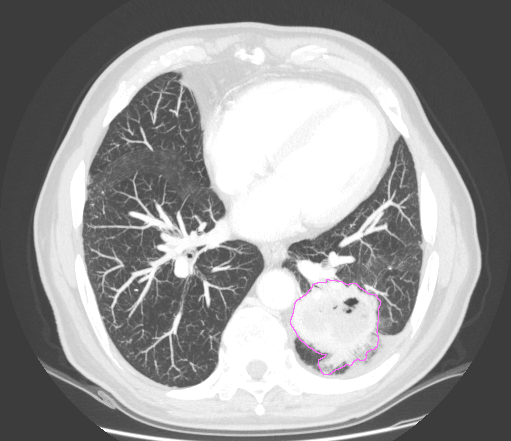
CT of the chest with intravenous contrast, axial maximum intensity projection, 9 mm slab, lung window settings.
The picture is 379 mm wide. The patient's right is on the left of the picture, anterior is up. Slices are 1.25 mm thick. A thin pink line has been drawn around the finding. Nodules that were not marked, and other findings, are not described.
Findings: Cavitating lung mass in the left lung, posteriorly, about 7.0 x 6.7 cm.
Conclusion: Cavitating lung mass in the left lung, 7.0 cm.